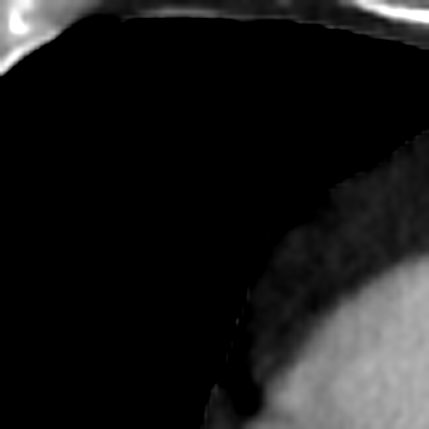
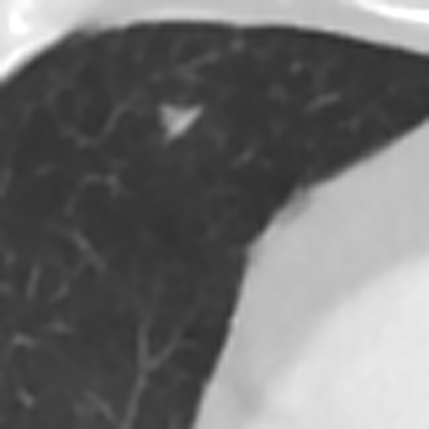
CT of the chest, enlarged transverse slice, shown in a soft-tissue window and a lung window.
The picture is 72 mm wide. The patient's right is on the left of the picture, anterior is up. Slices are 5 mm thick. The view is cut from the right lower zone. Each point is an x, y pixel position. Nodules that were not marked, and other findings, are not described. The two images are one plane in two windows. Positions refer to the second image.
A nodule is seen in the right lower lung; it measures about 0.7 x 0.6 cm on this slice. It lies at (178, 120).